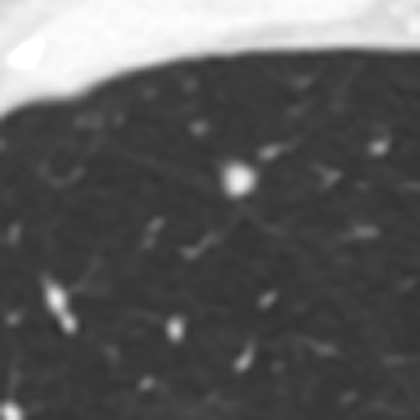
CT of the lungs, targeted axial image, lung window (level -550, width 1400 HU).
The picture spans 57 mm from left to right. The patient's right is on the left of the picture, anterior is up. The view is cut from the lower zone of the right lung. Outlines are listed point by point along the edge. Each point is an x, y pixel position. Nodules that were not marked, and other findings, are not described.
Description: There is a nodule in the right lower zone, surrounded by aerated lung, measuring about 0.5 x 0.4 cm. Its outline runs through 222,173 232,192 247,192 261,178 248,163 231,163.
IMPRESSION: Nodule in the right lower zone, 0.5 cm.